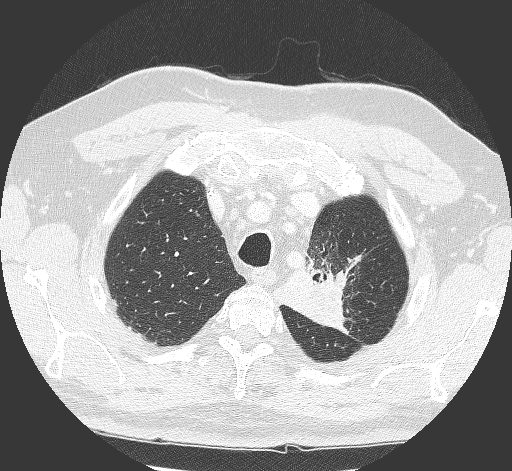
Thoracic CT, axial image, lung window settings.
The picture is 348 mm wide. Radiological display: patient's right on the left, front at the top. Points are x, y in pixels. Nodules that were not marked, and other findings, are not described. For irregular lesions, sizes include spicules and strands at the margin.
Findings: An irregular solid mass is seen in the left upper lobe, against the mediastinum or hilum; it measures about 6.2 x 5.6 cm on this slice. It lies at (321, 300).